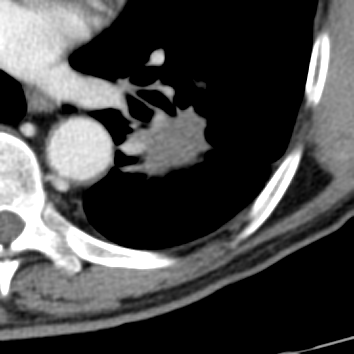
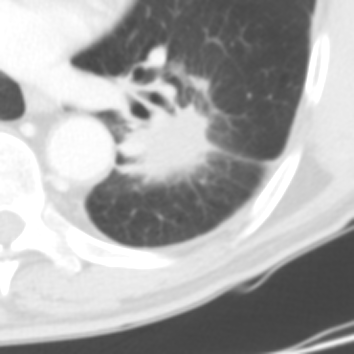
CT of the lungs, enlarged transverse slice, mediastinal window, then lung window.
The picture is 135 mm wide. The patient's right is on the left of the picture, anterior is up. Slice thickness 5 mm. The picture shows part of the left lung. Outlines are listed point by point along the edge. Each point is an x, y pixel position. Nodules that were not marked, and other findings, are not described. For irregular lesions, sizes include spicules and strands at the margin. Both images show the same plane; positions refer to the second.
FINDINGS: Solid mass in the left lung, about 37 x 24 mm. It is dense throughout, with no ground-glass part. It is of soft-tissue attenuation, about 40 HU. Its edge follows 206,120 195,107 179,109 176,117 167,115 129,136 145,152 139,167 125,171 149,179 200,163 196,156 211,148 204,142.
Conclusion: Solid mass in the left lung, 37 mm.